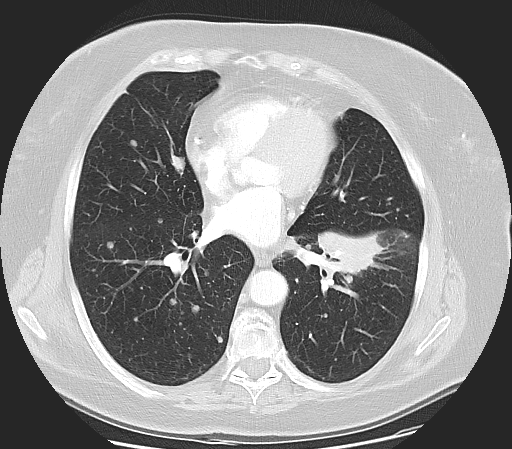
CT of the lungs, contrast-enhanced, transverse slice, lung window.
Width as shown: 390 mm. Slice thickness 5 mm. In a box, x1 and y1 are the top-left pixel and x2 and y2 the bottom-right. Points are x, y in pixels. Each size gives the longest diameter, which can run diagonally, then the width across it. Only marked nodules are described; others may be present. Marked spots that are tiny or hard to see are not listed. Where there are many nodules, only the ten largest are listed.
Numerous pulmonary lesions are seen on this slice. (1) Pulmonary nodule, 0.6 x 0.5 cm, in the right lung, surrounded by aerated lung, within x1=107 y1=242 x2=113 y2=248. (2) 0.6 x 0.6 cm pulmonary nodule in the right lung, anterior, away from the chest wall, within x1=130 y1=140 x2=137 y2=146. (3) Pulmonary nodule, 0.6 x 0.5 cm, in the right lung, posterior, surrounded by aerated lung, within x1=170 y1=299 x2=176 y2=305. (4) Solid pulmonary nodule, 1.4 x 1.0 cm, in the right lung, within x1=172 y1=156 x2=185 y2=171. (5) Pulmonary nodule, 0.4 x 0.3 cm, in the right lung, posterior, surrounded by aerated lung, at (182, 313). (6) Pulmonary nodule, 0.7 x 0.6 cm, in the right lung, posteriorly, surrounded by aerated lung, within x1=193 y1=305 x2=199 y2=313. (7) Pulmonary nodule, 0.5 x 0.4 cm, in the right lung, posterior, within x1=216 y1=337 x2=222 y2=342. (8) 0.4 x 0.4 cm pulmonary nodule in the left lung, at (308, 247). (9) 0.7 x 0.5 cm pulmonary nodule in the left lung, surrounded by aerated lung, within x1=345 y1=275 x2=352 y2=282. (10) 5.0 x 3.3 cm solid lung mass in the left lung, within x1=318 y1=230 x2=382 y2=273.